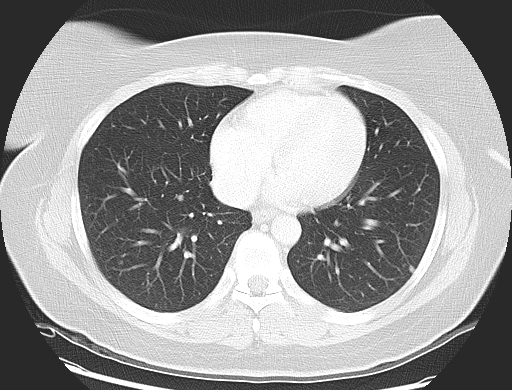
CT of the lungs, contrast-enhanced, series of seven axial images, cranial to caudal, lung window.
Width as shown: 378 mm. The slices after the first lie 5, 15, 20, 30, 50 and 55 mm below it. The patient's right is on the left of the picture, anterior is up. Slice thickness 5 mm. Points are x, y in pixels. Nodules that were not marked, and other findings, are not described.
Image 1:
This slice shows three pulmonary nodules. (1) 5 mm lung nodule in the right lower zone, posterior, at (121, 262). (2) Lung nodule, 6 mm, in the right lower lung, surrounded by aerated lung, at (181, 197). (3) Lung nodule, 7 x 5 mm, in the lower zone of the left lung, posteriorly, abutting the pleura, at (412, 269).
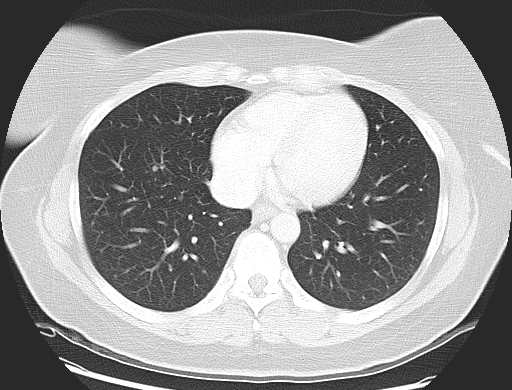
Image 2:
Two nodules are seen on this slice. (1) 6 mm lung nodule in the lower zone of the right lung, surrounded by aerated lung, at (155, 168). (2) 5 mm lung nodule in the right lower zone, surrounded by aerated lung, at (181, 197).
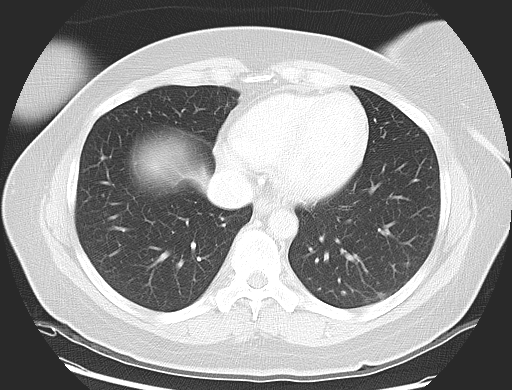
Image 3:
There are two pulmonary nodules on this slice. (1) Lung nodule, 4 mm, in the right lower zone, surrounded by aerated lung, at (103, 195). (2) 5 mm lung nodule in the left lower lung, posterior, peripheral, at (343, 293).
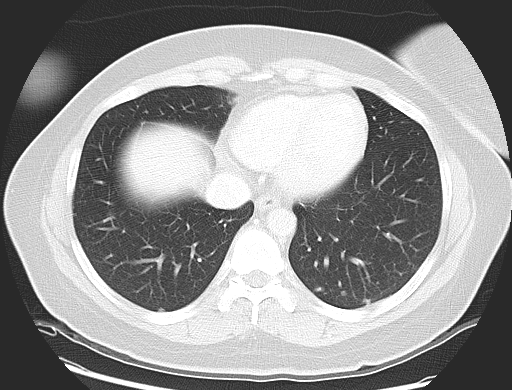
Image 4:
There are three pulmonary nodules on this slice. (1) 6 x 4 mm lung nodule in the right lower zone, posterior, in contact with the chest wall pleura, at (161, 310). (2) 5 mm lung nodule in the lower zone of the left lung, posterior, subpleural, at (343, 293). (3) 7 x 4 mm lung nodule in the lower zone of the left lung, posterior, against the costal pleura, at (366, 301).
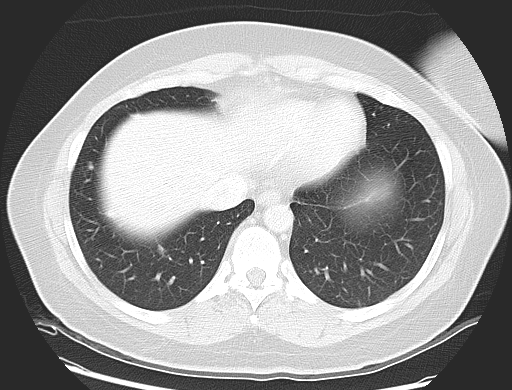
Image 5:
This slice shows two pulmonary nodules. (1) 6 x 4 mm lung nodule in the right lower lung, subpleural, at (91, 166). (2) 9 x 7 mm lung nodule in the right lower lobe, posterior, away from the chest wall, at (160, 250).
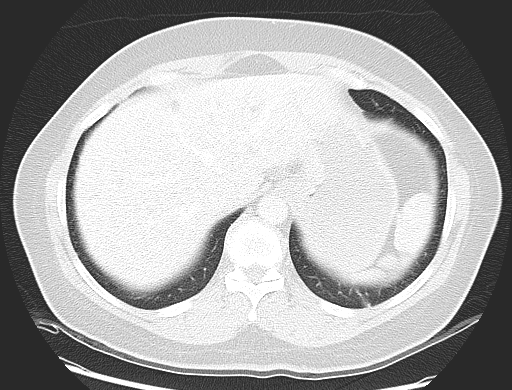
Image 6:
This slice shows a lung nodule of about 5 mm in the left lower zone, posteriorly. Location on the image: (369, 305).
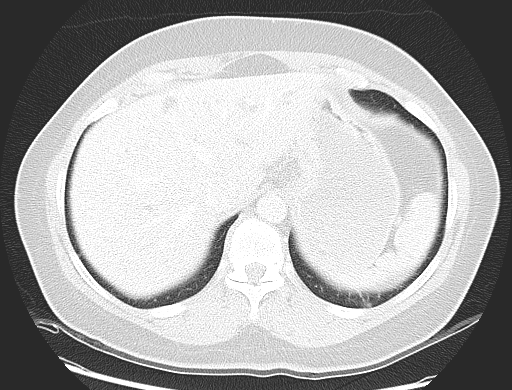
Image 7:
A lung nodule is seen in the left lower lung, posteriorly; it measures about 4 mm on this slice. It lies at (368, 305).
Summary: Multiple pulmonary nodules in both lungs.